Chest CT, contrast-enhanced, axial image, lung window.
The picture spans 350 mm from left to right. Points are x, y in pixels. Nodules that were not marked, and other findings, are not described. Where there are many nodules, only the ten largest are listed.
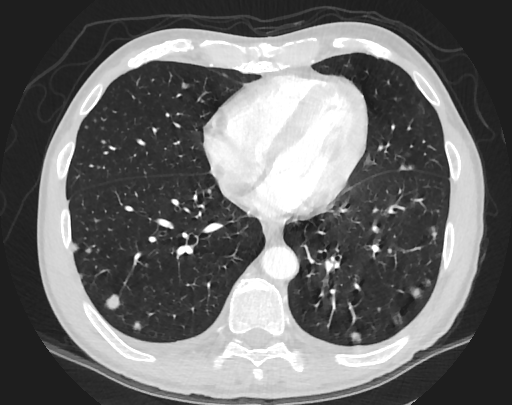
{"findings": "There are 11 pulmonary nodules on this slice. (1) 0.6 x 0.5 cm nodule in the lower zone of the right lung, at (76, 247). (2) 0.5 x 0.4 cm nodule in the lower zone of the right lung, at (88, 250). (3) 1.1 x 1.0 cm nodule in the right lower lung, posterior, abutting the pleura, at (113, 302). (4) 0.6 x 0.5 cm nodule in the right lower zone, posterior, subpleural, at (137, 326). (5) Nodule, 0.6 x 0.6 cm, in the right lower lung, anteriorly, at (184, 86). (6) 0.9 x 0.8 cm nodule in the left lower lung, posteriorly, in contact with the chest wall pleura, at (356, 337). (7) 1.0 x 0.5 cm nodule in the lower zone of the left lung, surrounded by aerated lung, at (410, 167). (8) 0.8 x 0.7 cm nodule in the left lower lung, posterior, at (416, 292). (9) Nodule, 0.6 x 0.5 cm, in the lower zone of the left lung, posterior, peripheral, at (428, 283). (10) 0.4 x 0.4 cm nodule in the lower zone of the left lung, at (433, 228).", "impression": "Multiple pulmonary nodules in both lungs, up to 1.1 cm here."}